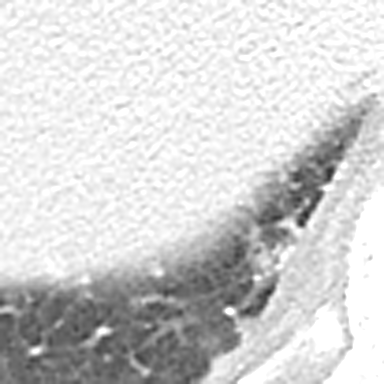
Thoracic CT, targeted axial image, lung window.
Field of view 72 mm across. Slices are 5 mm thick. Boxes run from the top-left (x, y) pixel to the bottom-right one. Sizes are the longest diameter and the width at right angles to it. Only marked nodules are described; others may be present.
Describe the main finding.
A nodule is seen in the lung; it measures about 9 mm on this slice.
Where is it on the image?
Location on the image: (250, 240) to (293, 279).